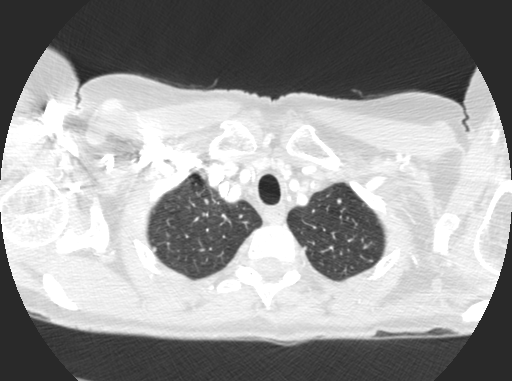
CT of the chest with intravenous contrast, transverse slice, lung window settings.
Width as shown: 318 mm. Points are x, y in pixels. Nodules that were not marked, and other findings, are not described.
FINDINGS: Three nodules are seen on this slice. (1) 4 mm nodule in the right upper lung, posteriorly, against the costal pleura, at (154, 248). (2) Nodule, 4 x 2 mm, in the left upper lung, abutting the mediastinal or hilar structures, at (305, 247). (3) 4 mm nodule in the left upper lung, anteriorly, peripheral, at (339, 201).
IMPRESSION: Multiple pulmonary nodules in both lungs, up to 4 mm here.